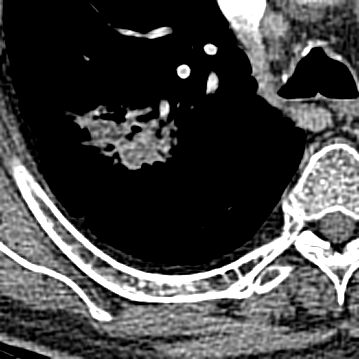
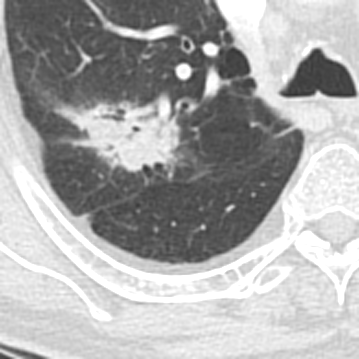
CT of the chest, enlarged transverse slice, shown in a soft-tissue window and a lung window.
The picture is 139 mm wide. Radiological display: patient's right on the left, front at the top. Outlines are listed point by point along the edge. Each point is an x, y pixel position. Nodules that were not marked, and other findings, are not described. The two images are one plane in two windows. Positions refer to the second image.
{"findings": "This slice shows a mass of about 4.9 x 3.2 cm in the lung.", "position": "Its edge follows (174, 158) (178, 125) (173, 116) (159, 116) (158, 95) (140, 104) (134, 101) (99, 101) (84, 107) (62, 105) (57, 110) (83, 134) (73, 143) (118, 168) (143, 172).", "impression": "Mass in the lung, 4.9 cm."}